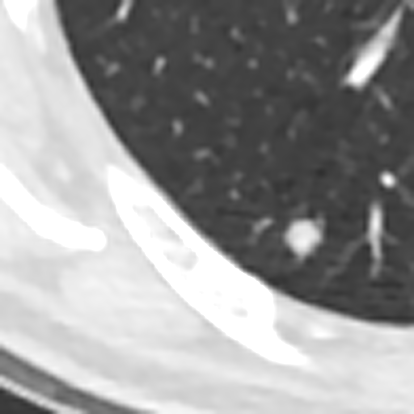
CT of the chest, magnified axial image, lung window settings.
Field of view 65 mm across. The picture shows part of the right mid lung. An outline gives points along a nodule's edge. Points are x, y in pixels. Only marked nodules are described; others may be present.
On this image: There is a solid pulmonary nodule in the right mid lung, measuring about 6 mm. Its edge follows 294,224 287,245 297,256 308,257 316,235 307,225.